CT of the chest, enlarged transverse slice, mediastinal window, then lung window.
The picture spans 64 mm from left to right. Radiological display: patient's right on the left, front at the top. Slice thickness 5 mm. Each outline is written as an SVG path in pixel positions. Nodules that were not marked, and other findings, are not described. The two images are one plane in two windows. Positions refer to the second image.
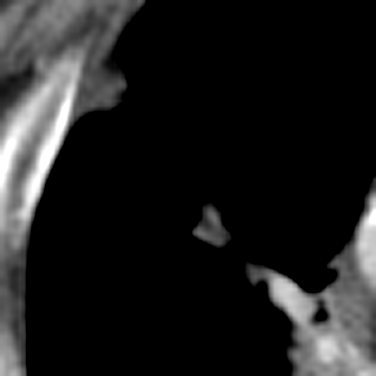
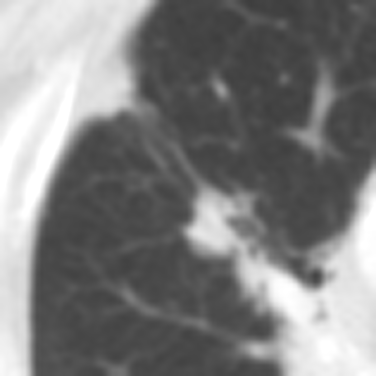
Findings: There is a nodule in the lung, measuring about 15 x 14 mm. Its edge follows M203 181L195 194V211L181 234L195 259L216 266L241 255L237 227L255 217L256 203L248 195Z.
IMPRESSION: 15 mm nodule in the lung.